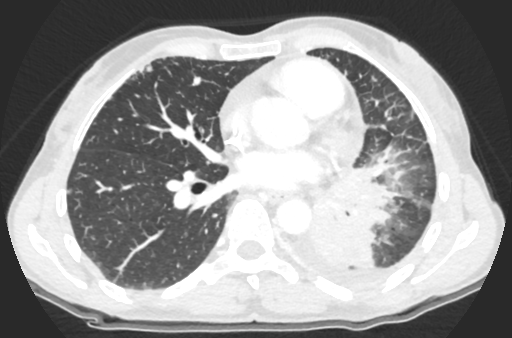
CT of the chest with intravenous contrast, axial slice, lung window.
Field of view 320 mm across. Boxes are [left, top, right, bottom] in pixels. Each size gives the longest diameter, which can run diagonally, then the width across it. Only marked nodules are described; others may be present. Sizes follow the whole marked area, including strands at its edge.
This slice shows at least two lesions. (1) 5 mm lung nodule in the right lung, anteriorly, against the costal pleura, within [147, 66, 153, 72]. (2) 83 x 50 mm group of merging nodules or irregular mass in the left lung, posteriorly, within [312, 145, 403, 268].